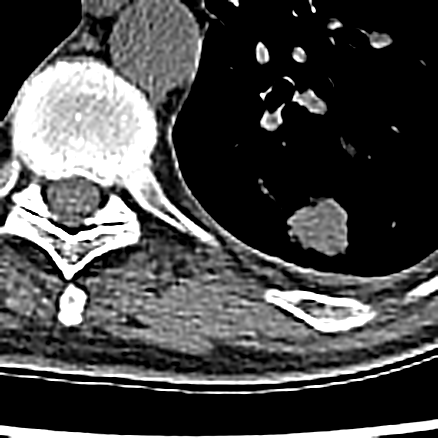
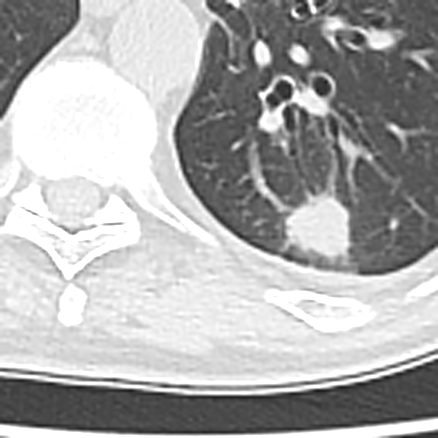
Thoracic CT, transverse slice, magnified, shown in a soft-tissue window and a lung window.
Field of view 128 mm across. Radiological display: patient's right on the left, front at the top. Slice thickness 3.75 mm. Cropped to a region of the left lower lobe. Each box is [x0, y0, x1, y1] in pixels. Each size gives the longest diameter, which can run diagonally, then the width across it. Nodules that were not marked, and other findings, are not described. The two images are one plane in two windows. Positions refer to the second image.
Solid nodule in the left lower lobe, about 21 x 19 mm. It is dense throughout, with no ground-glass part. On the soft-tissue window it remains visible, about 10 HU. Its bounding box is [282, 196, 354, 261].